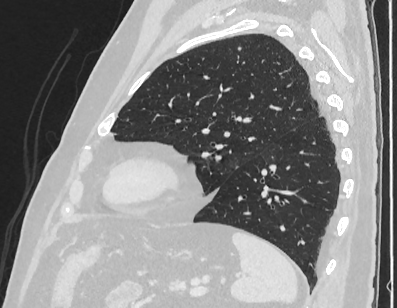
CT of the lungs with intravenous contrast, sagittal reconstruction, lung window settings.
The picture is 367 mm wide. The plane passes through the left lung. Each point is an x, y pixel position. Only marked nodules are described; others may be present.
FINDINGS: Pulmonary nodule in the left upper lobe, about 0.5 x 0.4 cm. Position: (239, 48).
Summary: 0.5 cm pulmonary nodule in the left upper lobe.